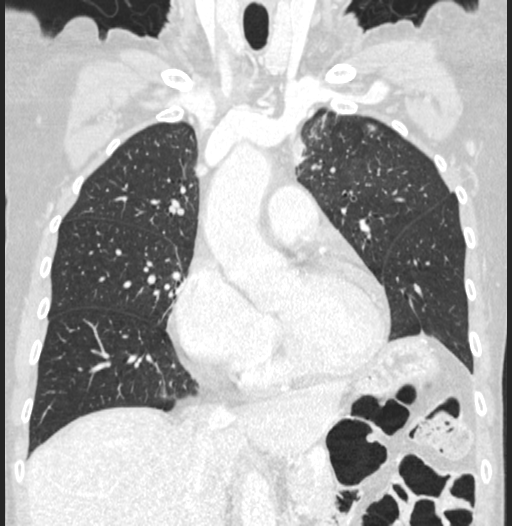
CT of the chest, coronal reconstruction, lung window settings.
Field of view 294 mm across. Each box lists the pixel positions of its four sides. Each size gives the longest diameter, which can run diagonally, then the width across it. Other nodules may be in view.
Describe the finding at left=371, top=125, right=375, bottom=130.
Lung nodule in the left upper lobe, about 0.3 x 0.3 cm.